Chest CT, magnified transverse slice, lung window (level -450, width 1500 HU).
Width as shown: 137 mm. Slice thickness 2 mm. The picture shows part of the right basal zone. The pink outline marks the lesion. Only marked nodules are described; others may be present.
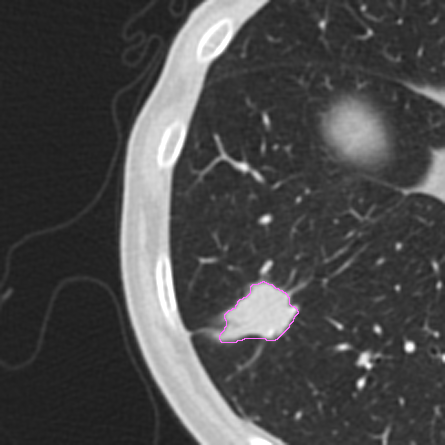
Findings: This slice shows a solid nodule of about 25 x 17 mm in the right basal lung, subpleural.
Summary: Solid nodule in the right basal zone, 25 mm.